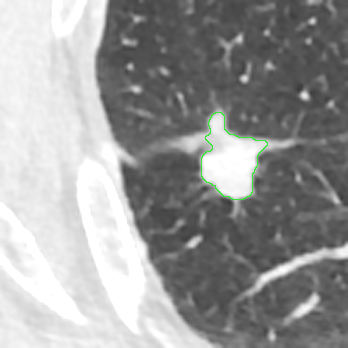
Chest CT, targeted axial slice, lung window settings.
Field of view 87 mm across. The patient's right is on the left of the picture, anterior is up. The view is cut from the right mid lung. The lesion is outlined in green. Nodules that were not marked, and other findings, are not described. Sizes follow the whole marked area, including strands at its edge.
- Findings: Irregular solid pulmonary nodule in the right mid lung, about 2.2 x 1.7 cm.
- Appearance: It is dense throughout, with no ground-glass part.
- Impression: 2.2 cm solid pulmonary nodule in the mid zone of the right lung.